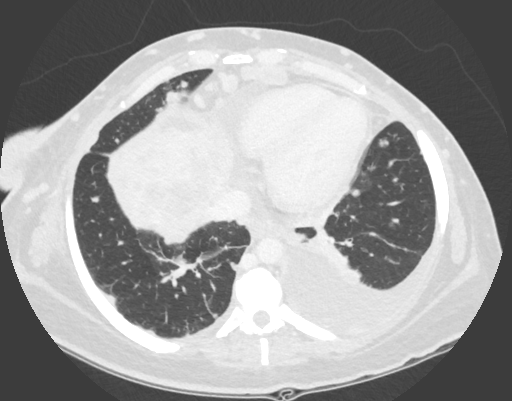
CT of the lungs with intravenous contrast, series of six axial images, cranial to caudal, lung window.
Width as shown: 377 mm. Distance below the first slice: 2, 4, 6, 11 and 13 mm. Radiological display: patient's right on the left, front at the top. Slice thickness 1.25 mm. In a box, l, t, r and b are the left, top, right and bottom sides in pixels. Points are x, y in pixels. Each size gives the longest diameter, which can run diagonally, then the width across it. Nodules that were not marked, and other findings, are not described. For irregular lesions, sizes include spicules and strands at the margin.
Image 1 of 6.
This slice shows at least six nodules. (1) Irregular nodule or cluster of touching nodules, 9 by 5 mm, in the basal zone of the right lung, within l=91, t=196, r=102, b=203. (2) 4 mm pulmonary nodule in the basal zone of the right lung, anterior, at (117, 141). (3) 6 mm pulmonary nodule in the basal zone of the right lung, anterior, peripheral, within l=181, t=80, r=188, b=87. (4) Pulmonary nodule, 8 by 6 mm, in the left basal lung, within l=352, t=188, r=360, b=197. (5) 8 by 5 mm pulmonary nodule in the basal zone of the left lung, anterior, within l=368, t=164, r=378, b=170. (6) Pulmonary nodule, 8 mm, in the left basal zone, anterior, within l=381, t=138, r=389, b=148.
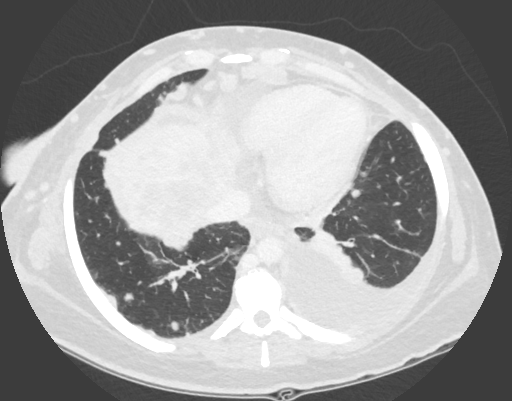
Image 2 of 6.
Four nodules are seen on this slice. (1) 6 mm pulmonary nodule in the basal zone of the right lung, posteriorly, within l=125, t=293, r=133, b=301. (2) 8 mm pulmonary nodule in the right basal lung, posteriorly, within l=171, t=321, r=179, b=331. (3) Pulmonary nodule, 7 mm, in the basal zone of the left lung, within l=351, t=190, r=359, b=198. (4) Pulmonary nodule, 5 mm, in the basal zone of the left lung, within l=361, t=172, r=367, b=177.
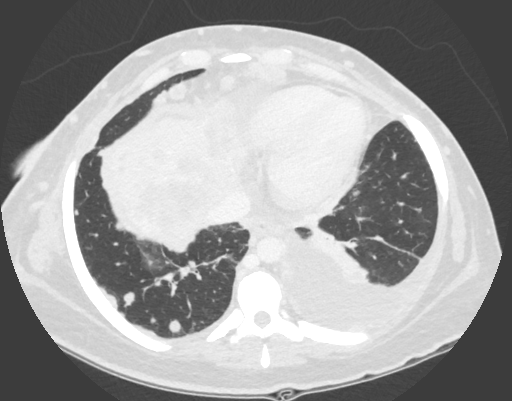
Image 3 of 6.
There are three pulmonary nodules on this slice. (1) Pulmonary nodule, 12 by 7 mm, in the right basal lung, posteriorly, close to the pleura, within l=124, t=293, r=135, b=306. (2) Pulmonary nodule, 5 mm, in the basal zone of the right lung, posteriorly, close to the pleura, at (152, 320). (3) 12 by 10 mm pulmonary nodule in the right basal lung, posterior, subpleural, within l=169, t=320, r=181, b=334.
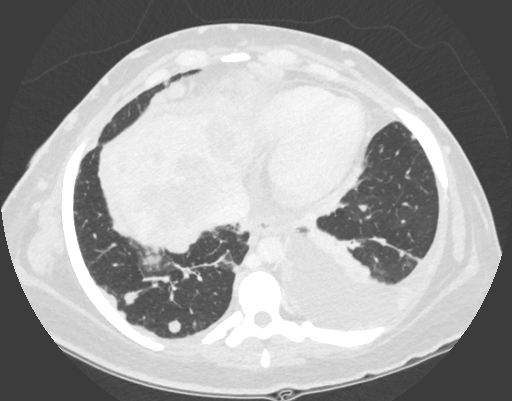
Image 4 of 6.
There are four pulmonary nodules on this slice. (1) 11 by 8 mm pulmonary nodule in the right basal zone, posteriorly, subpleural, within l=125, t=293, r=137, b=305. (2) Pulmonary nodule, 11 by 10 mm, in the basal zone of the right lung, posterior, close to the pleura, within l=168, t=320, r=181, b=333. (3) 8 mm pulmonary nodule in the left basal zone, surrounded by aerated lung, within l=358, t=204, r=368, b=213. (4) 5 by 3 mm pulmonary nodule in the basal zone of the left lung, anteriorly, at (414, 137).
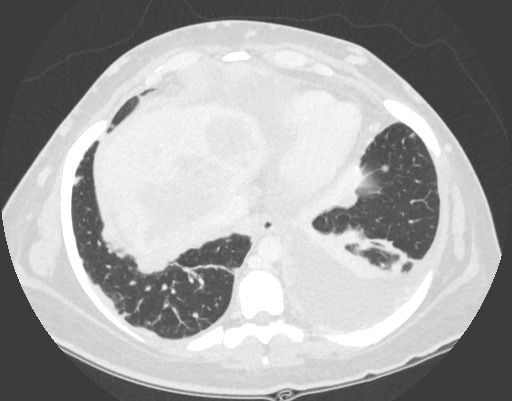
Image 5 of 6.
At least five lesions are seen on this slice. (1) Irregular nodule or cluster of touching nodules, 10 by 6 mm, in the basal zone of the right lung, abutting the pleura, within l=72, t=176, r=84, b=185. (2) 29 by 13 mm pulmonary nodule in the right basal zone, within l=103, t=224, r=127, b=258. (3) 34 by 15 mm group of merging nodules or irregular mass in the right basal zone, within l=133, t=254, r=178, b=273. (4) Pulmonary nodule, 7 mm, in the left basal zone, within l=381, t=164, r=389, b=172. (5) Pulmonary nodule, 5 mm, in the basal zone of the left lung, anterior, in contact with the chest wall pleura, within l=408, t=133, r=414, b=138.
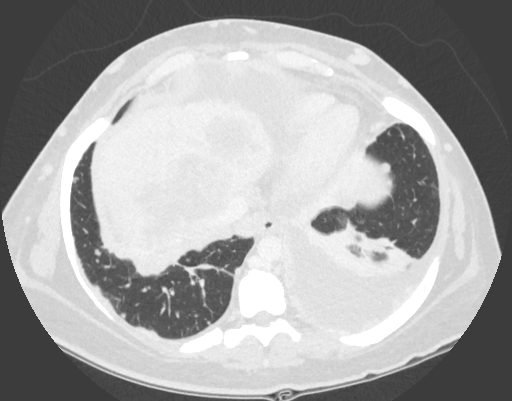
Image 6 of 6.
This slice shows three pulmonary nodules. (1) 6 mm pulmonary nodule in the right basal lung, at (97, 252). (2) Pulmonary nodule, 6 by 4 mm, in the right basal zone, posteriorly, in contact with the chest wall pleura, within l=119, t=312, r=125, b=320. (3) 9 by 7 mm pulmonary nodule in the left basal zone, within l=382, t=163, r=391, b=174.
IMPRESSION: Multiple pulmonary lesions in both lungs.